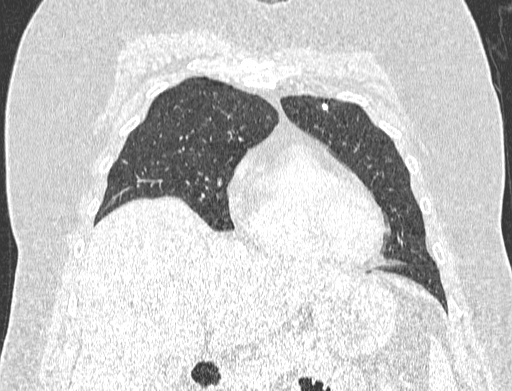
CT of the lungs, coronal reformat, lung window.
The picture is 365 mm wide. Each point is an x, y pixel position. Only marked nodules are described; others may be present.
{"findings": "This plane shows a nodule of about 0.6 x 0.5 cm in the left upper lung.", "position": "It lies at (325, 106).", "impression": "Upper zone of the left lung: nodule, 0.6 cm."}